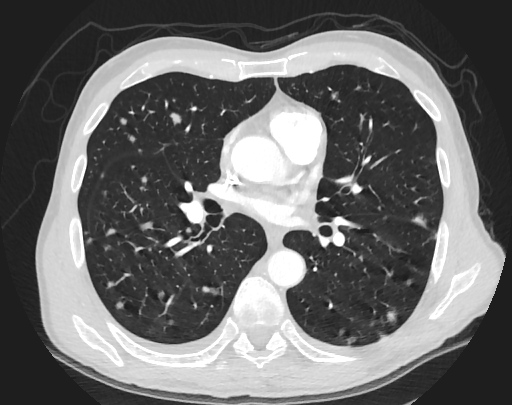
CT of the lungs with intravenous contrast, six axial slices from top to bottom, lung window (level -450, width 1500 HU).
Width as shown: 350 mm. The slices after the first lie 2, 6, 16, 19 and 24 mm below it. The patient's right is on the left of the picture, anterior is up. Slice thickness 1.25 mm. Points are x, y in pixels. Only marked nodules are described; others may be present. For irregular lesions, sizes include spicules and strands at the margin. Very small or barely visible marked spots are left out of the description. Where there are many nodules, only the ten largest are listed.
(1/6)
This slice shows many nodules. (1) 8 x 5 mm nodule in the right mid lung, at (110, 232). (2) Nodule, 5 mm, in the mid zone of the right lung, posterior, close to the pleura, at (111, 283). (3) Nodule, 6 x 4 mm, in the right mid lung, anteriorly, close to the pleura, at (122, 120). (4) 9 x 6 mm nodule in the right mid lung, surrounded by aerated lung, at (150, 224). (5) Nodule, 9 x 6 mm, in the right mid lung, anterior, surrounded by aerated lung, at (177, 119). (6) 13 x 6 mm nodule in the right mid zone, posteriorly, away from the chest wall, at (205, 289). (7) Nodule, 6 x 4 mm, in the left lung, posteriorly, peripheral, at (341, 331). (8) 7 x 5 mm nodule in the left lung, posterior, at (352, 340). (9) Nodule, 9 mm, in the left lung, posterior, close to the pleura, at (392, 316). (10) 5 mm nodule in the left lung, posterior, at (409, 282).
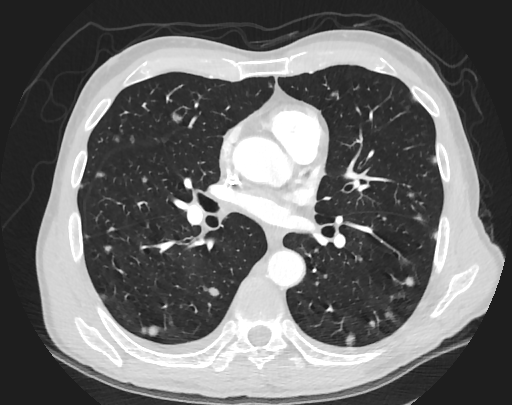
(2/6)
This slice shows many nodules. (1) Nodule, 6 x 4 mm, in the mid zone of the right lung, at (100, 175). (2) 5 mm nodule in the mid zone of the right lung, at (108, 247). (3) Nodule, 12 x 8 mm, in the mid zone of the right lung, posterior, close to the pleura, at (153, 330). (4) Nodule, 8 x 6 mm, in the right mid zone, anteriorly, at (176, 117). (5) 8 x 6 mm nodule in the right mid zone, posteriorly, away from the chest wall, at (214, 292). (6) Nodule, 9 mm, in the left lung, posterior, in contact with the chest wall pleura, at (350, 340). (7) 4 mm nodule in the left lung, posteriorly, at (372, 323). (8) Nodule, 5 mm, in the left lung, posterior, at (388, 315). (9) 8 mm nodule in the left lung, posterior, subpleural, at (409, 281). (10) Nodule, 6 x 4 mm, in the left lung, against the costal pleura, at (434, 159).
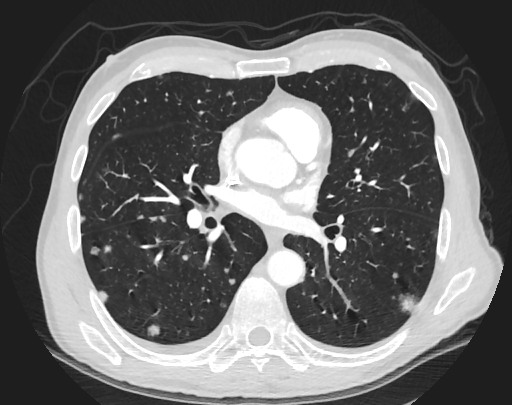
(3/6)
Numerous pulmonary nodules are seen on this slice. (1) 7 mm nodule in the right mid lung, at (95, 250). (2) 8 x 5 mm nodule in the right mid zone, posteriorly, against the costal pleura, at (103, 294). (3) Nodule, 6 x 4 mm, in the right mid lung, at (108, 248). (4) Nodule, 10 x 9 mm, in the right mid lung, posterior, peripheral, at (153, 330). (5) Nodule, 6 x 4 mm, in the right mid zone, away from the chest wall, at (162, 218). (6) 6 x 4 mm nodule in the mid zone of the right lung, anterior, at (229, 93). (7) 5 mm nodule in the right mid lung, posteriorly, at (231, 281). (8) 7 x 4 mm nodule in the left lung, at (352, 152). (9) 5 mm nodule in the left lung, posterior, away from the chest wall, at (394, 275). (10) 16 x 16 mm nodule in the left lung, posterior, abutting the pleura, at (408, 303).
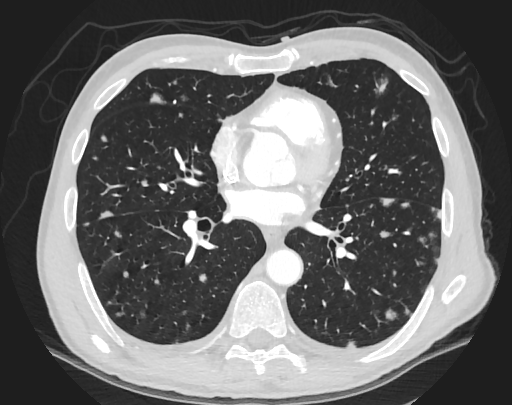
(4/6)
This slice shows many nodules. (1) 8 x 4 mm nodule in the right lung, anteriorly, peripheral, at (102, 137). (2) Nodule, 12 x 4 mm, in the right lung, at (106, 214). (3) 6 x 4 mm nodule in the right lung, at (117, 233). (4) 10 x 8 mm nodule in the right lung, anterior, away from the chest wall, at (155, 97). (5) 6 mm nodule in the right lung, posterior, surrounded by aerated lung, at (202, 277). (6) 6 mm nodule in the lower zone of the left lung, posteriorly, against the costal pleura, at (351, 344). (7) Nodule, 8 x 5 mm, in the left lower zone, away from the chest wall, at (384, 234). (8) Nodule, 11 x 6 mm, in the left lower lung, at (388, 202). (9) 9 mm nodule in the left lower zone, posterior, subpleural, at (390, 315). (10) 6 x 4 mm nodule in the left lower lung, surrounded by aerated lung, at (406, 204).
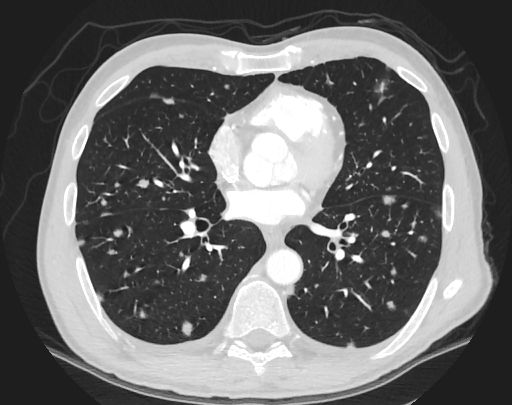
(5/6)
Numerous pulmonary nodules are seen on this slice. (1) Nodule, 6 x 4 mm, in the right lung, away from the chest wall, at (104, 203). (2) 6 mm nodule in the right lung, surrounded by aerated lung, at (117, 233). (3) 9 x 7 mm nodule in the right lung, surrounded by aerated lung, at (144, 184). (4) 6 x 4 mm nodule in the right lung, posterior, at (143, 315). (5) 18 x 5 mm elongated, band-like lesion in the right lung, anteriorly, away from the chest wall, at (169, 101). (6) Nodule, 12 x 8 mm, in the right lung, posterior, subpleural, at (187, 327). (7) Nodule, 6 mm, in the left lower zone, at (384, 234). (8) Nodule, 10 x 8 mm, in the lower zone of the left lung, at (390, 200). (9) 6 mm nodule in the lower zone of the left lung, posterior, at (390, 305). (10) 6 mm nodule in the lower zone of the left lung, subpleural, at (424, 239).
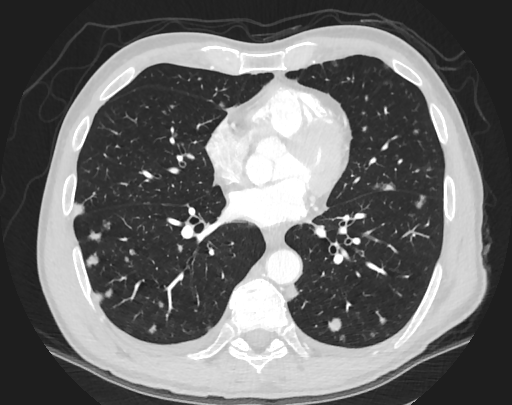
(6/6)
This slice shows many nodules. (1) 12 x 8 mm nodule in the right lung, abutting the pleura, at (79, 208). (2) 12 x 8 mm nodule in the right lower zone, at (94, 260). (3) Cluster of touching nodules or irregular nodule, 10 x 9 mm, in the lower zone of the right lung, at (94, 236). (4) 9 x 5 mm nodule in the right lung, posteriorly, in contact with the chest wall pleura, at (100, 295). (5) 8 x 6 mm cluster of touching nodules or irregular nodule in the lower zone of the right lung, at (107, 225). (6) Nodule, 7 x 5 mm, in the right lung, posterior, against the costal pleura, at (108, 294). (7) Nodule, 13 x 9 mm, in the left lower lung, posteriorly, at (292, 293). (8) 11 x 10 mm nodule in the left lower zone, posterior, subpleural, at (335, 326). (9) 16 x 6 mm nodule in the lower zone of the left lung, at (383, 186). (10) 10 x 6 mm nodule in the left lower lung, at (419, 204).
Impression: Multiple pulmonary nodules in both lungs.